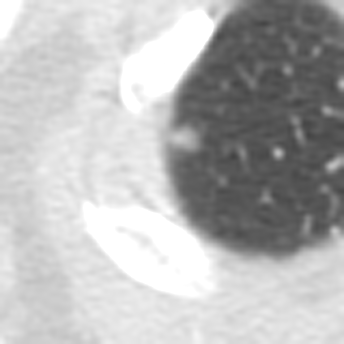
CT of the chest, four magnified axial slices from top to bottom, lung window settings.
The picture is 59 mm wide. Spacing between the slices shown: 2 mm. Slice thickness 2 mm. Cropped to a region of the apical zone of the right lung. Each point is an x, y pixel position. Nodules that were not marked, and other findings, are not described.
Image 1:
A solid nodule is seen in the right apical zone; it measures about 0.7 x 0.5 cm on this slice. It lies at (188, 139).
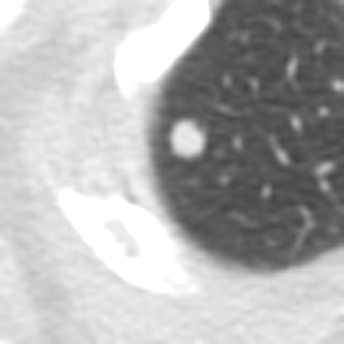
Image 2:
A round solid nodule is seen in the apical zone of the right lung, close to the pleura; it measures about 0.7 x 0.6 cm on this slice. It lies at (189, 141).
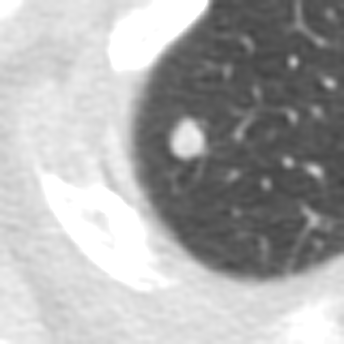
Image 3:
This slice shows a solid nodule of about 0.8 x 0.6 cm in the right apical zone, close to the pleura. It is dense throughout, with no ground-glass part. Location on the image: (189, 138).
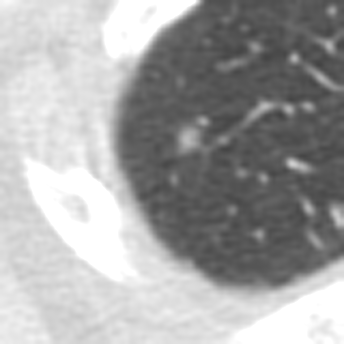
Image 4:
There is a solid nodule in the right apical lung, measuring about 0.5 x 0.4 cm. This slice passes near its lower edge. Location on the image: (190, 143).
Impression: Solid nodule in the right apical lung. It has a volume of about 210 mm³ and a craniocaudal extent of 8 mm.